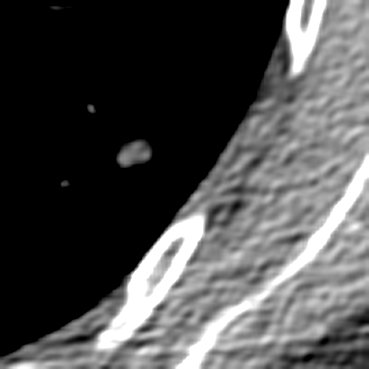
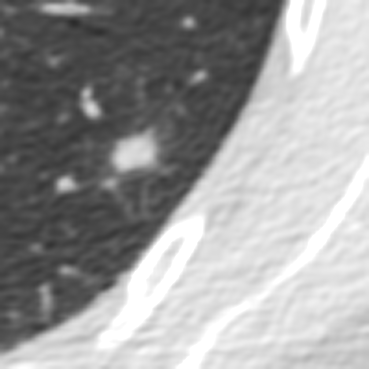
CT of the lungs, magnified axial slice, shown in a soft-tissue window and a lung window.
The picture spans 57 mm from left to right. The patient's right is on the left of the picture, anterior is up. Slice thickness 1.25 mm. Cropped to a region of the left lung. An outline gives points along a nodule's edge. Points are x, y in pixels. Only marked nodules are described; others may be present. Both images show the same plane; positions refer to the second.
Pulmonary nodule in the left lung, close to the pleura, about 5 mm. Outline: 150,145 144,140 127,144 122,163 148,165.